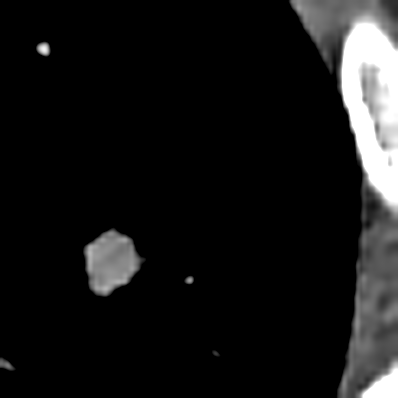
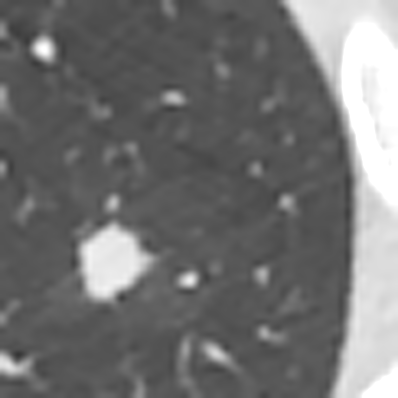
Chest CT, axial image, magnified, shown in a soft-tissue window and a lung window.
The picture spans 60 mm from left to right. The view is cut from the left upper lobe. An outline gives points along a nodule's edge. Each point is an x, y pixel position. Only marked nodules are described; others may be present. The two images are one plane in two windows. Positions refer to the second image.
- Findings: This slice shows a solid nodule of about 12 x 10 mm in the left upper lobe, surrounded by aerated lung.
- Appearance: It is of soft-tissue attenuation, about 30 HU.
- Position: Its edge follows 127,229 107,229 85,246 85,282 105,303 149,269 141,243.
- Impression: 12 mm solid nodule in the left upper lobe.